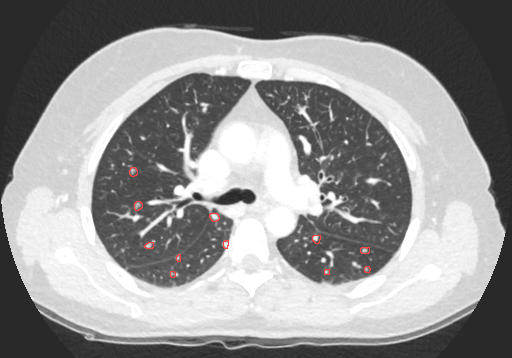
CT of the chest with intravenous contrast, transverse slice, lung window settings.
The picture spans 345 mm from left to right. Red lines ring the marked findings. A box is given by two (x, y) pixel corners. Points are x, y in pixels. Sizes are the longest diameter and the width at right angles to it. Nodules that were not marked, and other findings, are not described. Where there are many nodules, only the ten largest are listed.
There are 11 pulmonary nodules on this slice. (1) 5 mm nodule in the right lung, away from the chest wall, within (130, 168)-(136, 175). (2) 5 mm nodule in the upper zone of the right lung, within (135, 202)-(141, 209). (3) 5 x 3 mm nodule in the right lung, posteriorly, away from the chest wall, within (145, 243)-(152, 247). (4) Nodule, 3 mm, in the right lung, posterior, at (172, 273). (5) 6 mm nodule in the right lung, within (210, 214)-(218, 220). (6) Nodule, 5 x 3 mm, in the right lung, posteriorly, at (225, 243). (7) Nodule, 5 mm, in the left lung, posteriorly, surrounded by aerated lung, within (313, 236)-(319, 242). (8) Nodule, 3 mm, in the left lung, posterior, subpleural, at (327, 271). (9) Nodule, 5 mm, in the left lung, posterior, within (361, 248)-(368, 252). (10) Nodule, 4 mm, in the left lung, posterior, close to the pleura, at (367, 269).